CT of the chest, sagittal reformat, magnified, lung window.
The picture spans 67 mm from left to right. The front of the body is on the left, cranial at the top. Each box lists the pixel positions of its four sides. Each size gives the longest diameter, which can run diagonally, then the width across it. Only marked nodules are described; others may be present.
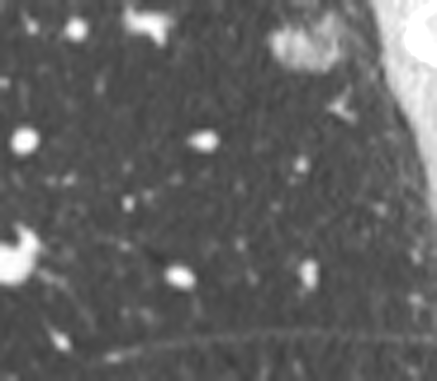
{"findings": "This plane shows a subsolid nodule of about 11 by 10 mm in the lung.", "position": "left=275, top=20, right=344, bottom=71."}